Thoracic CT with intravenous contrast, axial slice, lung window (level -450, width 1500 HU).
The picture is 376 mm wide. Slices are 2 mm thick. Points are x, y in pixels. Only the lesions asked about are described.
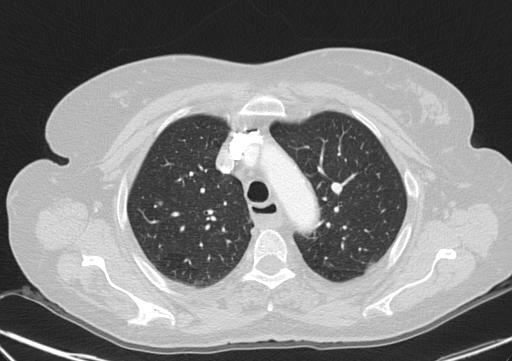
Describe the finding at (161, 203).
Subsolid lung nodule in the right upper lobe, away from the chest wall, about 4 mm. It is mainly of ground-glass density.